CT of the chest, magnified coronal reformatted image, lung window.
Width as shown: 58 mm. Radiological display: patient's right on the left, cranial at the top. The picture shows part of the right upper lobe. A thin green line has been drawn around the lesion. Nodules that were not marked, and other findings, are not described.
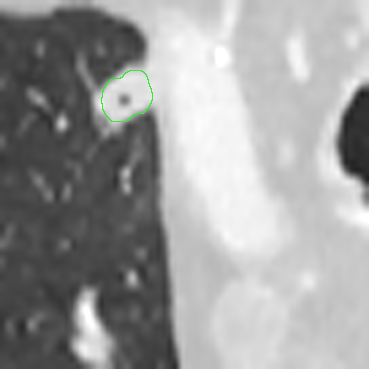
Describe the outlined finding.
There is a solid nodule in the right upper lobe, measuring about 9 by 7 mm.
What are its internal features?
It is of uniform soft-tissue density and hides the vessels within it.